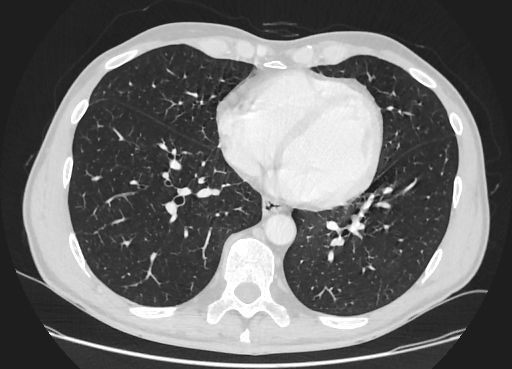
Thoracic CT with intravenous contrast, three axial slices from top to bottom, lung window.
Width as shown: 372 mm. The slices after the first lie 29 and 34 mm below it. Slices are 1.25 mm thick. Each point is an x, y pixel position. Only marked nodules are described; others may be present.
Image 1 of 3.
No marked nodule on this slice.
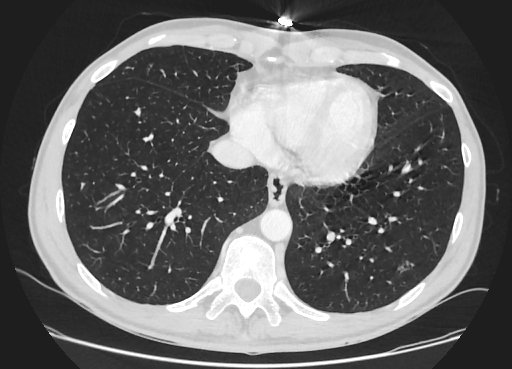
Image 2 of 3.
Nodule in the left lower lung, posterior, about 7 mm. It lies at (402, 269).
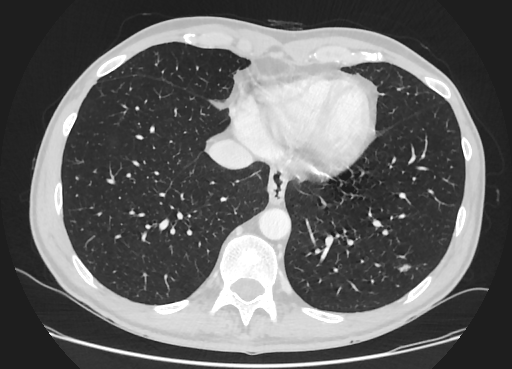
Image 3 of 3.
The nodule measures about 11 by 7 mm here. Location on the image: (405, 268).
Impression: Nodule in the left lower zone. It is 11 by 7 mm at its widest and spans 8 mm craniocaudally.